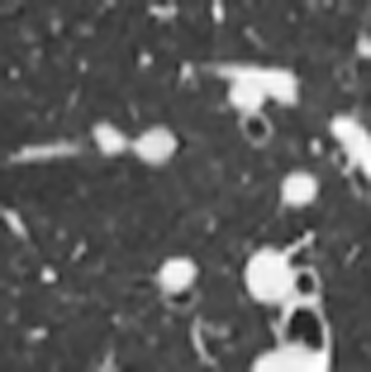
Thoracic CT, targeted coronal reformatted image, lung window settings.
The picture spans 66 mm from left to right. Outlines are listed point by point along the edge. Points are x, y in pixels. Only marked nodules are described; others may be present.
There is a solid nodule in the lung, measuring about 0.7 x 0.6 cm. It is of uniform soft-tissue density and hides the vessels within it. Its edge follows 141,146 144,159 163,160 177,141 170,133 148,133.